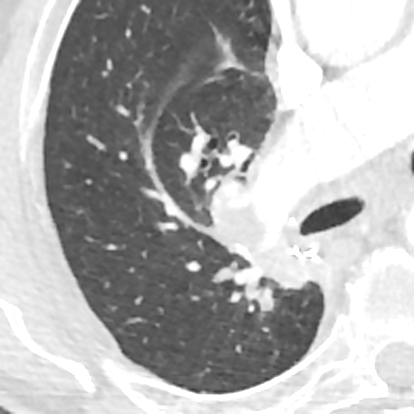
Thoracic CT, series of six enlarged axial images, cranial to caudal, lung window.
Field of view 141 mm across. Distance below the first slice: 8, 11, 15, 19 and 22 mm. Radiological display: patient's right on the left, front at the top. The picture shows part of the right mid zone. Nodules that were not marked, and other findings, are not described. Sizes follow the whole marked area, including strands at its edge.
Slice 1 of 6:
There is a solid mass in the right mid lung, measuring about 17 x 12 mm.
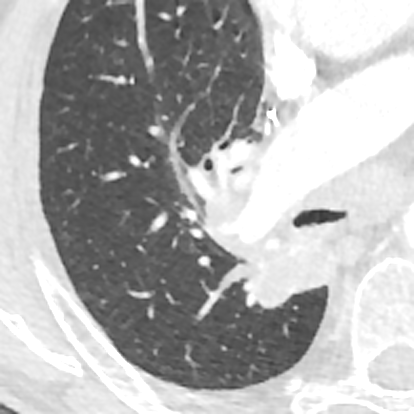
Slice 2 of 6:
About 29 x 16 mm here.
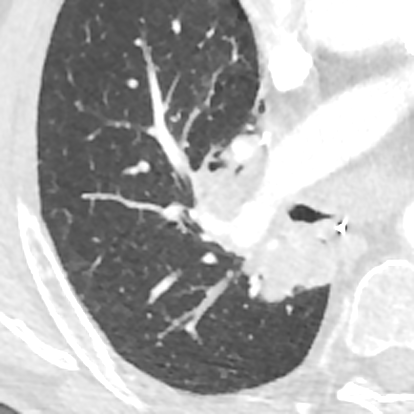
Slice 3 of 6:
It measures about 30 x 23 mm on this slice. It is dense throughout, with no ground-glass part.
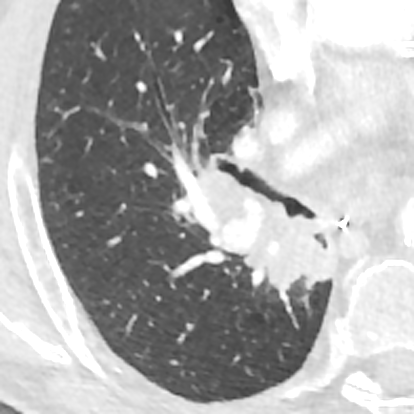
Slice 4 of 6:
The mass measures about 26 x 20 mm here.
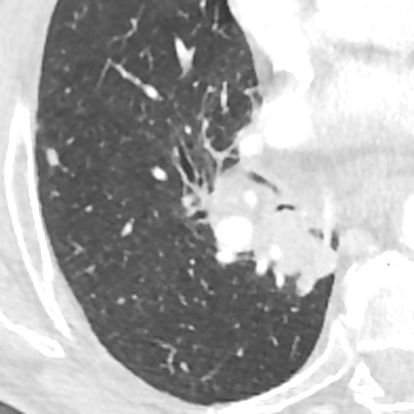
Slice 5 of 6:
At this level it is about 28 x 21 mm.
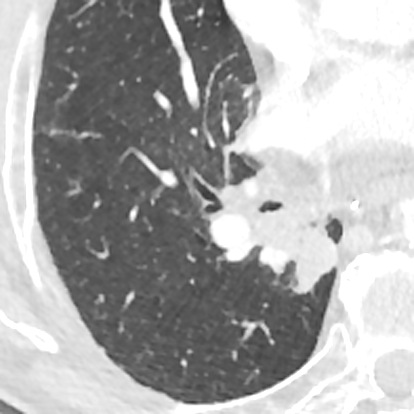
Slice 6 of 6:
The mass measures about 32 x 24 mm here.
IMPRESSION: Solid mass in the mid zone of the right lung, up to 32 mm on these images.